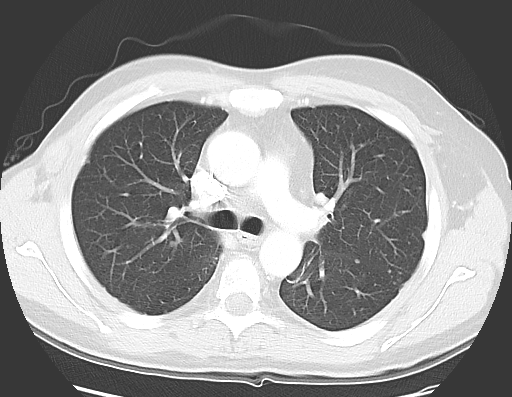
Chest CT, contrast-enhanced, axial slice, lung window (level -600, width 1500 HU).
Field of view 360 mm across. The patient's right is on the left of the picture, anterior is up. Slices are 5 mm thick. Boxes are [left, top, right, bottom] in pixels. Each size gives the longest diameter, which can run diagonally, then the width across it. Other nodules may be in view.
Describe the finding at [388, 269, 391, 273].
Nodule in the left lung, posteriorly, about 4 mm.
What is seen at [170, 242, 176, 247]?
Nodule in the right lung, surrounded by aerated lung, about 5 mm.
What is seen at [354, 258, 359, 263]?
Nodule in the left lung, away from the chest wall, about 5 mm.